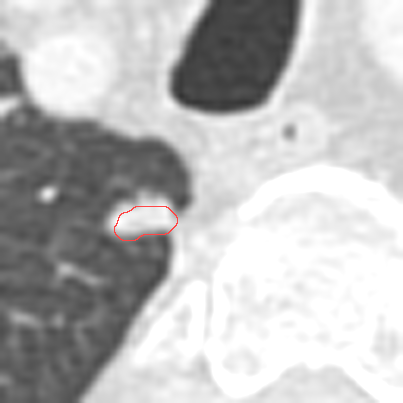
CT of the chest, axial image, magnified, lung window (level -600, width 1600 HU).
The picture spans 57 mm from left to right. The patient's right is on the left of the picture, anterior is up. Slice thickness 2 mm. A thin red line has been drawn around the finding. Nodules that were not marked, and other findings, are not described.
A solid nodule is seen in the lung, against the mediastinum or hilum; it measures about 8 x 4 mm on this slice. It is dense throughout, with no ground-glass part.